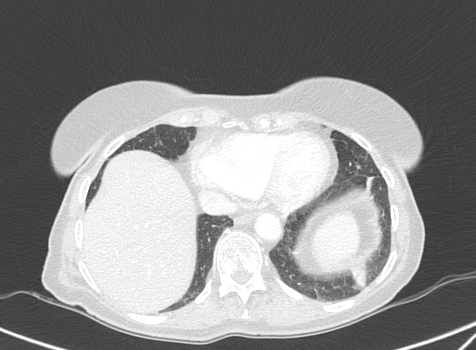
CT of the lungs, contrast-enhanced, transverse slice, lung window (level -600, width 1600 HU).
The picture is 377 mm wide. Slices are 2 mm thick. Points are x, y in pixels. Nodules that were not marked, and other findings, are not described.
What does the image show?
This slice shows a nodule of about 0.4 x 0.4 cm in the basal zone of the left lung.
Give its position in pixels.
Location on the image: (359, 167).